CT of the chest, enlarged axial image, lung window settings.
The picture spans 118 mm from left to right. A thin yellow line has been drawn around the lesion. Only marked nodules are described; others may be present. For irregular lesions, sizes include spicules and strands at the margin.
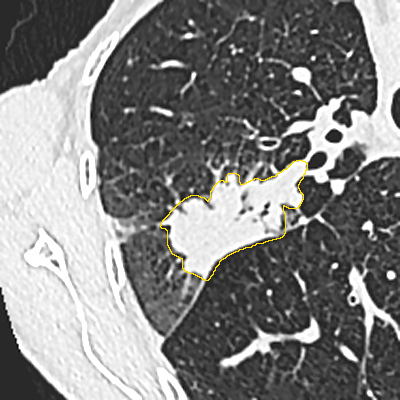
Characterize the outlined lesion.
Irregular mass or group of merging nodules in the lung, about 47 x 26 mm.